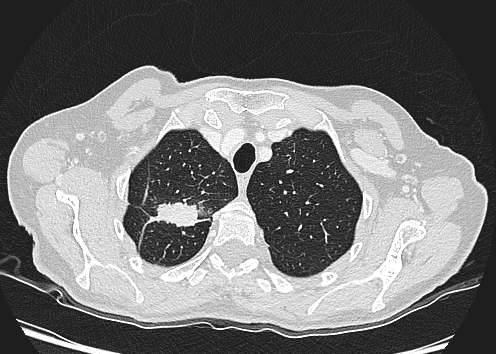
CT of the chest with intravenous contrast, transverse slice through the upper lungs, lung window.
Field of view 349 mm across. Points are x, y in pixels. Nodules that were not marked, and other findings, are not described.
Solid lung mass in the right upper lung, about 38 x 18 mm. It lies at (181, 214).